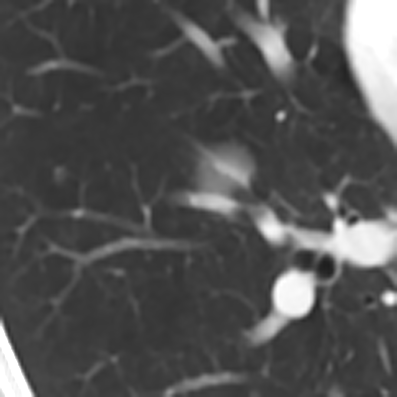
Chest CT, magnified transverse slice, lung window settings.
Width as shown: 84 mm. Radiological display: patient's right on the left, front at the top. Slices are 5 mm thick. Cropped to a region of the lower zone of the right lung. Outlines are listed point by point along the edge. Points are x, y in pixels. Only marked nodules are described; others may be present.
{"findings": "A solid lung nodule is seen in the right lower lung; it measures about 1.3 x 1.0 cm on this slice.", "position": "Its edge follows (223, 144) (204, 158) (200, 184) (207, 192) (230, 196) (254, 176) (255, 159) (238, 145)."}